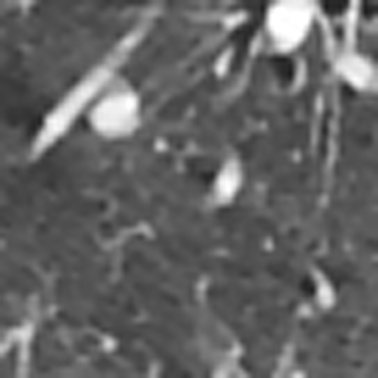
Chest CT, targeted axial slice, lung window (level -550, width 1400 HU).
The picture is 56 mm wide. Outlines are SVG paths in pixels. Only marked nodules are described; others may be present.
- Findings: Solid nodule in the lung, surrounded by aerated lung, about 7 mm.
- Appearance: It is dense throughout, with no ground-glass part.
- Position: Its edge follows M107 101L100 110L101 130L131 137L138 129L137 102Z.